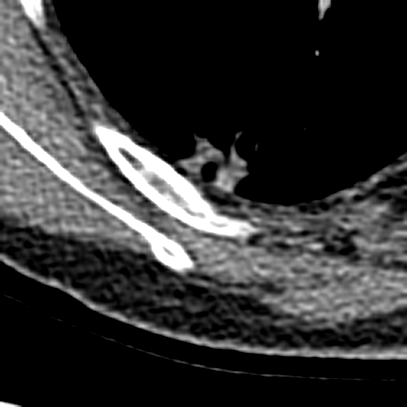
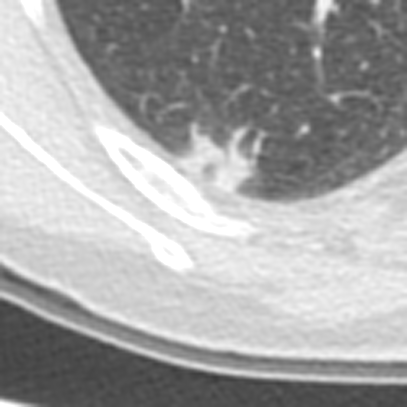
Chest CT, axial slice, magnified, shown in a soft-tissue window and a lung window.
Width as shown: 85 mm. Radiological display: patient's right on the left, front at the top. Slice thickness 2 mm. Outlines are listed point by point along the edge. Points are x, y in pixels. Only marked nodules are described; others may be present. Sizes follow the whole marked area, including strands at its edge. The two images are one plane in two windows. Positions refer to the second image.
On this image: Irregular nodule or cluster of touching nodules in the lung, abutting the pleura, about 18 x 14 mm. It is dense throughout, with no ground-glass part. Its edge follows (190, 124) (189, 140) (176, 157) (200, 178) (239, 191) (256, 174) (256, 158) (243, 150) (246, 131) (239, 127) (222, 142).